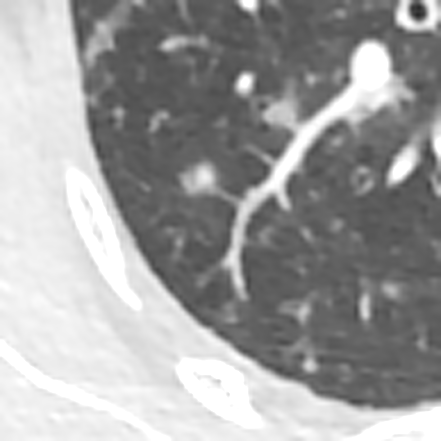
CT of the chest, enlarged axial image, lung window settings.
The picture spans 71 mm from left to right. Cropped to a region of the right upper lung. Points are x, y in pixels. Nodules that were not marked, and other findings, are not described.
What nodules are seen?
This slice shows two pulmonary nodules. (1) Lung nodule, 0.4 x 0.3 cm, in the right upper lung, at (204, 181). (2) 0.5 x 0.4 cm lung nodule in the right lung, surrounded by aerated lung, at (286, 115).